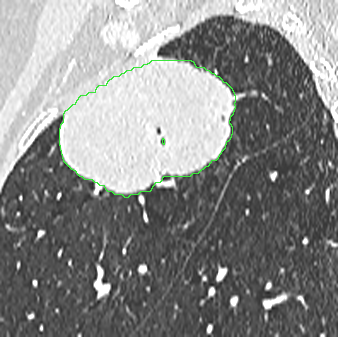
Thoracic CT, sagittal reconstruction, magnified, lung window.
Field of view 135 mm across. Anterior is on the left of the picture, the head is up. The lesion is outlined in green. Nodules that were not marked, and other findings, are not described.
- Findings: A solid mass is seen in the lung; it measures about 72 by 48 mm on this plane.
- Impression: 72 mm solid mass in the lung.